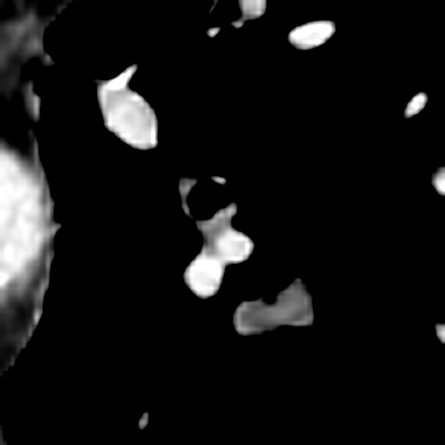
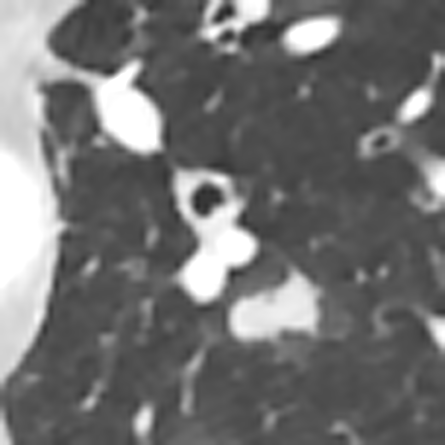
CT of the lungs, enlarged axial image, mediastinal window, then lung window.
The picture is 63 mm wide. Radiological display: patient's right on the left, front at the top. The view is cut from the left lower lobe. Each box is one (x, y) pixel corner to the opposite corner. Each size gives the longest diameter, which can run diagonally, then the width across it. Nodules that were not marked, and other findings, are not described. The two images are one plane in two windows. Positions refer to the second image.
Findings: Solid nodule in the left lower lobe, away from the chest wall, about 15 by 9 mm. It is dense throughout, with no ground-glass part. Location on the image: (223, 272) to (321, 350).
Impression: Solid nodule in the left lower lobe, 15 mm.